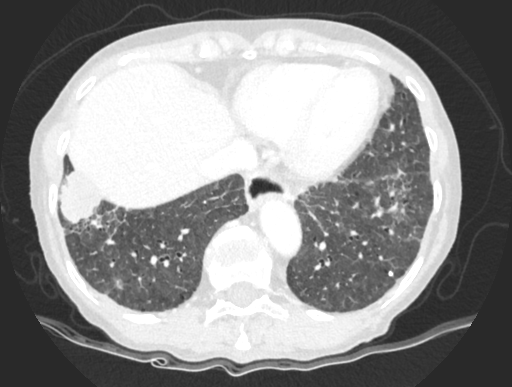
CT of the lungs, contrast-enhanced, four axial slices from top to bottom, lung window (level -550, width 1400 HU).
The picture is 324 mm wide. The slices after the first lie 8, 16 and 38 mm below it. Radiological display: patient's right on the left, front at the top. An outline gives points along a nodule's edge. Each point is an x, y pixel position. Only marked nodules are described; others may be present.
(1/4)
A solid lesion is seen in the right lower zone; it measures about 3.5 x 2.9 cm on this slice. It is dense throughout, with no ground-glass part. Its edge follows 79,170 75,170 66,177 67,184 62,186 62,192 59,195 61,212 74,224 81,219 87,219 94,214 93,210 100,205 105,197.
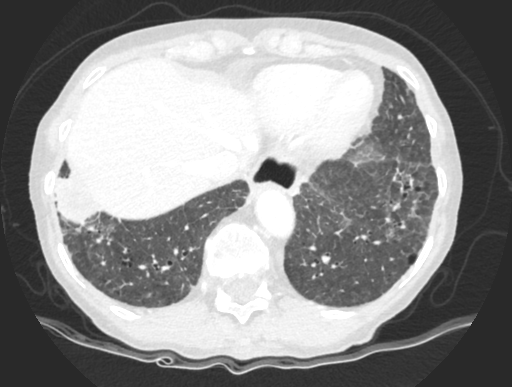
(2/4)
This slice shows a solid lesion of about 3.8 x 2.9 cm in the lower zone of the right lung. Its edge follows 73,167 68,178 57,178 55,191 57,193 57,209 67,220 82,225 88,218 100,213 103,210 91,195 79,172.
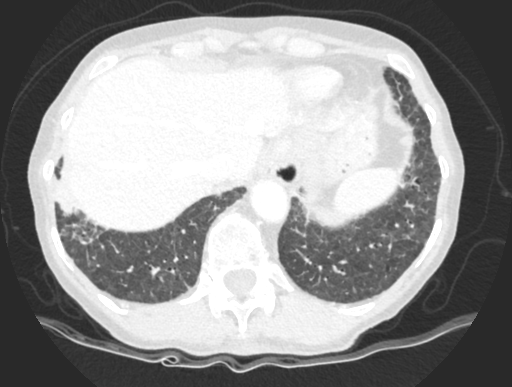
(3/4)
A solid lesion is seen in the right lower lung; it measures about 2.6 x 1.3 cm on this slice. This slice passes near its lower edge. Outline: 55,176 55,202 57,202 60,208 68,214 73,210 78,210 79,206 69,190 66,182 58,179.
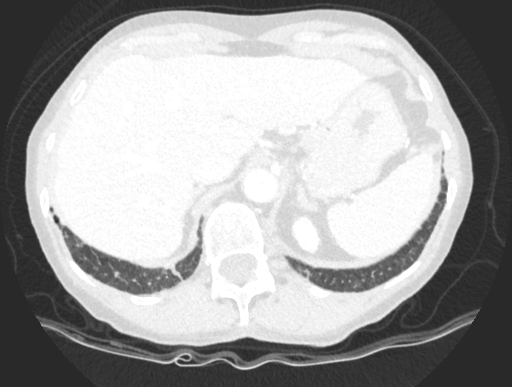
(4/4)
No marked nodule on this slice.
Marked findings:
Solid lesion in the lower zone of the right lung, up to 3.8 cm on these images.